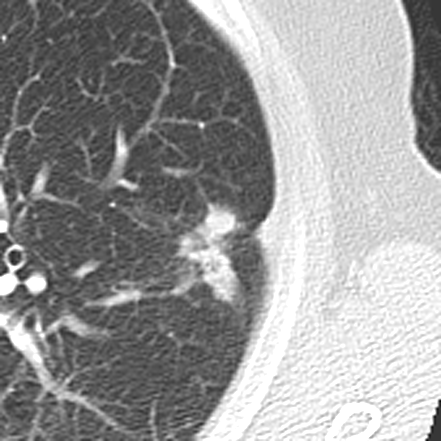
CT of the chest, five magnified axial slices from top to bottom, lung window.
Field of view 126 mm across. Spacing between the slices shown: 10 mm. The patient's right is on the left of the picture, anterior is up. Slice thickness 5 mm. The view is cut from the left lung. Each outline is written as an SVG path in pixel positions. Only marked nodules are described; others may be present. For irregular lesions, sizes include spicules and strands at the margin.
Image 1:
Solid mass in the left lung, about 30 x 18 mm. Outline: M220 209L204 222L195 224L182 236L179 245L193 257L201 270L204 291L212 309L246 310L249 303L231 261L234 215L228 209Z.
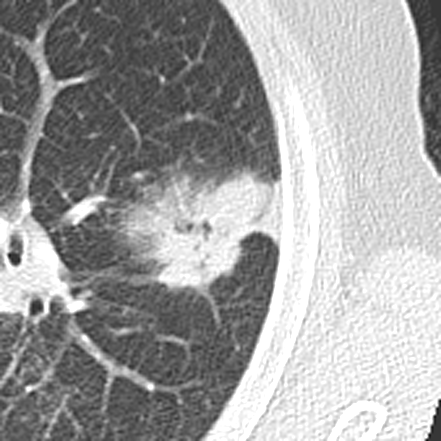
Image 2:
About 45 x 30 mm here. Its outline runs through M257 170H233L222 180H181L147 211L118 217V231L150 260L161 289H185L201 276H221L257 260L265 236V181Z.
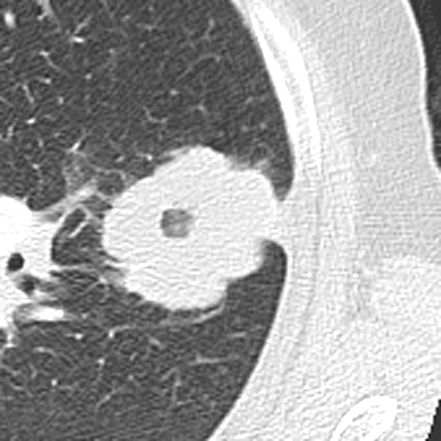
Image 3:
The mass measures about 53 x 47 mm here. Its edge follows M231 149L189 146L129 180L104 214H97V236L112 254V277L131 299L150 307H214L248 282L278 233L281 210L273 192Z.
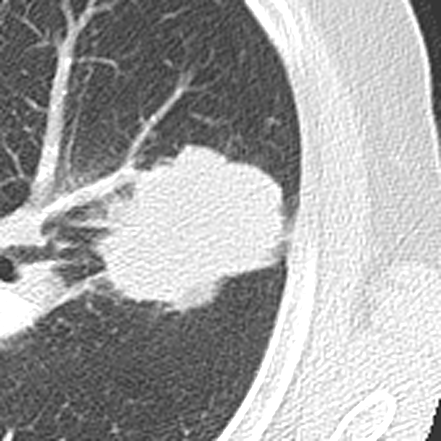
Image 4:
The mass measures about 58 x 48 mm here. Its outline runs through M262 165L226 149L209 133H189L152 157L107 230L86 241V259L115 296L130 302L217 299L231 281L273 264L281 197Z.
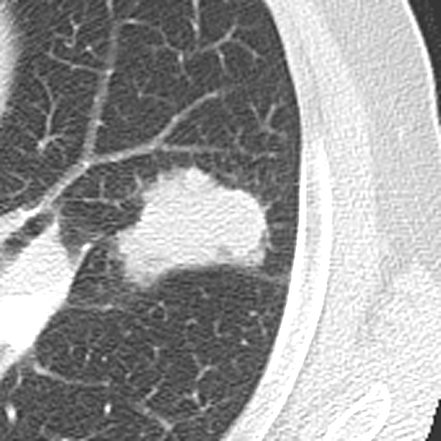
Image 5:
At this level it is about 44 x 35 mm. Its edge follows M247 191L186 167L158 172L146 184L149 222L123 230L128 285L145 288L160 268L260 254L268 223Z.
IMPRESSION: Solid mass in the left lung, up to 58 mm on these images.